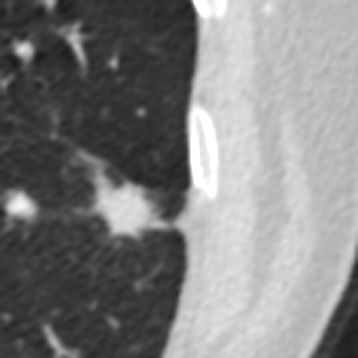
CT of the lungs, enlarged transverse slice, lung window (level -450, width 1500 HU).
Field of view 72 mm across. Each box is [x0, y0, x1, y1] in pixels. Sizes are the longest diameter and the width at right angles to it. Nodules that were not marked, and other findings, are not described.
Findings: There is a solid nodule in the lung, measuring about 9 mm. It is larger on the slices below. It lies within [106, 195, 149, 232].